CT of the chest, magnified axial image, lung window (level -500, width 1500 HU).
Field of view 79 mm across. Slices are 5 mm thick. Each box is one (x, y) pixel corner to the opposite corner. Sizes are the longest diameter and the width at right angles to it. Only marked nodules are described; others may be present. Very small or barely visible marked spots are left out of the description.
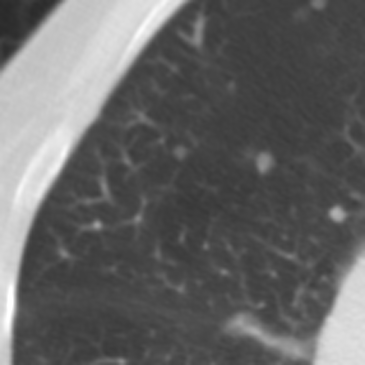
On this image: This slice shows at least three nodules. (1) 3 mm nodule, surrounded by aerated lung, within (174, 148) to (187, 160). (2) Nodule, 5 mm, within (258, 153) to (277, 173). (3) 4 mm nodule, within (332, 204) to (349, 221).
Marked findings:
Multiple pulmonary nodules, up to 5 mm here.